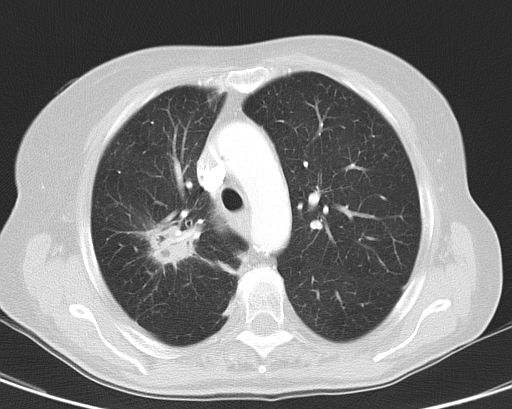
Thoracic CT, axial image at the level of the upper lung zones, lung window.
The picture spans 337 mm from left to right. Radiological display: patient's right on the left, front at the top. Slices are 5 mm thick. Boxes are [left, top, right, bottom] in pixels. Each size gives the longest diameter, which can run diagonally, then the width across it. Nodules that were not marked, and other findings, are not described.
Findings: Solid mass in the right upper lobe, about 32 x 26 mm. It lies within [146, 226, 189, 265].